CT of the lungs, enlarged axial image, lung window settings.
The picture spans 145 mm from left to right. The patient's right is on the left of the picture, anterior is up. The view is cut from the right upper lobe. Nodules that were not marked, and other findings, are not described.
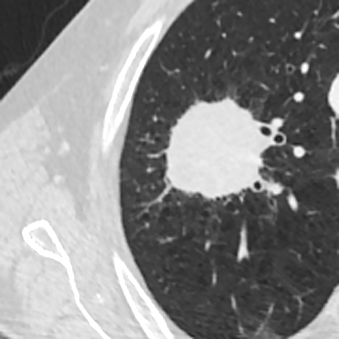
{"findings": "A solid lung mass is seen in the right upper lobe, surrounded by aerated lung; it measures about 54 by 43 mm on this slice.", "impression": "Right upper lobe: solid lung mass, 54 mm."}